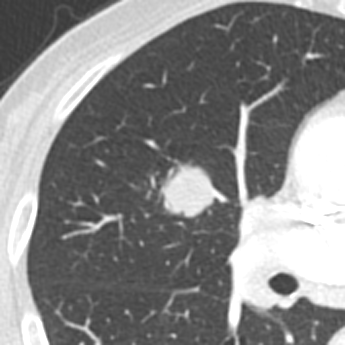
Thoracic CT, series of six enlarged axial images, cranial to caudal, lung window (level -600, width 1600 HU).
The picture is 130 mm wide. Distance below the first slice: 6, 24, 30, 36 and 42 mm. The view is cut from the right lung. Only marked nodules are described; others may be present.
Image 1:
A solid nodule is seen in the right lung; it measures about 21 by 20 mm on this slice. It is larger on the slices below.
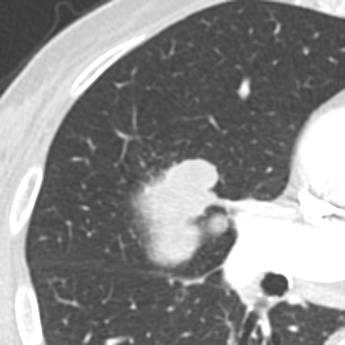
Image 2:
A solid mass is seen in the right lung; it measures about 43 by 34 mm on this slice. It is larger on the slices below.
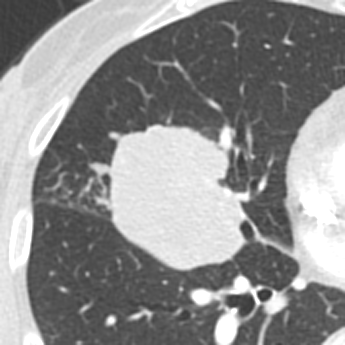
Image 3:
There is a solid mass in the right lung, measuring about 60 by 49 mm. It is dense throughout, with no ground-glass part.
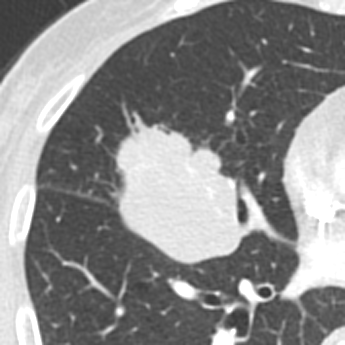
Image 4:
Solid mass in the right lung, about 64 by 44 mm.
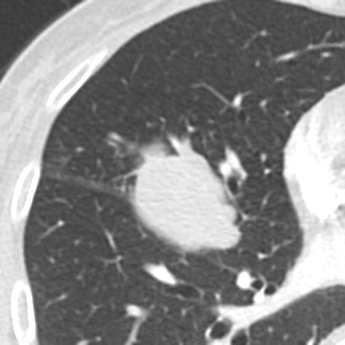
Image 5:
Solid mass in the right lung, about 46 by 31 mm. It is larger on the slices above.
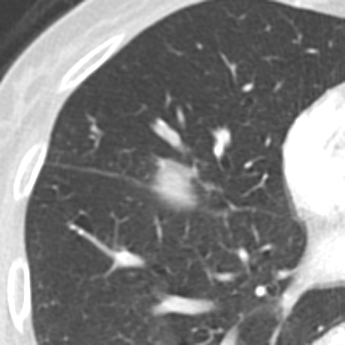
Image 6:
Solid nodule in the right lung, about 23 by 18 mm. This slice passes near its lower edge.
IMPRESSION: Solid mass in the right lung, up to 64 mm on these images.